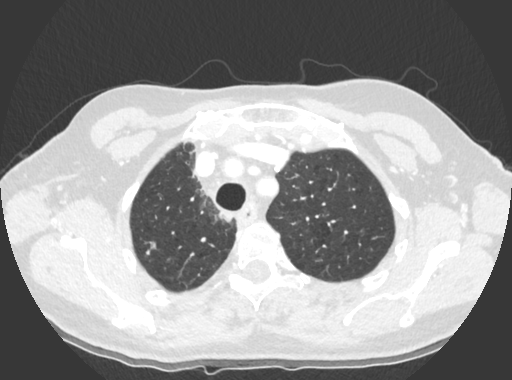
CT of the chest with intravenous contrast, axial image, lung window (level -600, width 1500 HU).
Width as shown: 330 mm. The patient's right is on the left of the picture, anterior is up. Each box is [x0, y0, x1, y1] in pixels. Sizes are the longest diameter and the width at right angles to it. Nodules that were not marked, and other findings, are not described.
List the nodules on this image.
At least two nodules are seen on this slice. (1) Cluster of touching nodules or irregular nodule, 1.0 x 0.6 cm, in the right apical zone, subpleural, within [146, 241, 156, 254]. (2) Solid lung nodule, 1.0 x 0.7 cm, in the apical zone of the right lung, against the mediastinum or hilum, within [218, 212, 233, 223].